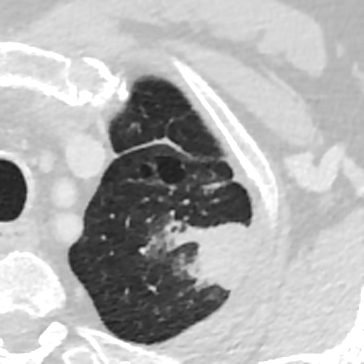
CT of the chest, four magnified axial slices from top to bottom, lung window (level -450, width 1500 HU).
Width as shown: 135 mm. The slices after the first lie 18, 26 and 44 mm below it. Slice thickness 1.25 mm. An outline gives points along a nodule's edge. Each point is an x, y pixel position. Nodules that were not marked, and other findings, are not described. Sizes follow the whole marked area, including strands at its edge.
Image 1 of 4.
A solid mass is seen in the lung; it measures about 42 x 30 mm on this slice. It is larger on the slices below. Outline: 146,245 147,250 177,252 175,274 192,279 198,291 233,289 252,257 256,227 227,222 186,226 181,231 182,223 172,220 164,238 152,237.
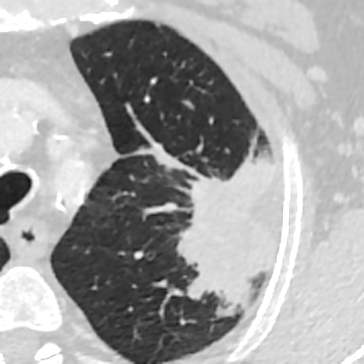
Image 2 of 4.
It measures about 70 x 37 mm on this slice. It is of uniform soft-tissue density and hides the vessels within it. Its outline runs through 256,135 230,178 208,177 191,186 191,221 179,255 195,272 189,296 210,295 217,318 254,305 256,285 279,253 283,172 272,146 260,148.
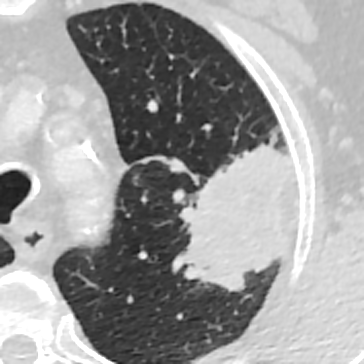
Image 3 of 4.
At this level it is about 66 x 42 mm. Its edge follows 276,126 267,141 222,165 183,206 181,255 192,281 241,291 249,273 260,274 283,261 297,219 299,190 293,161.
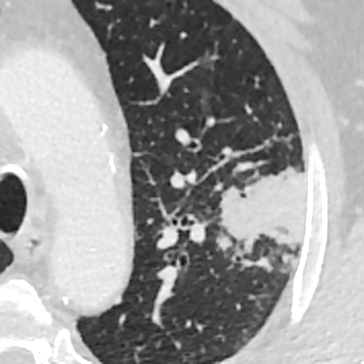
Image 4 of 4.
It measures about 42 x 38 mm on this slice. Outline: 286,167 243,197 235,187 222,196 230,237 216,241 225,252 235,241 245,256 268,238 289,251 281,261 291,272 307,175.
Conclusion: Solid mass in the lung, up to 70 mm on these images. A lung mass over 3 cm is treated as cancer until proven otherwise and usually needs PET/CT and tissue sampling.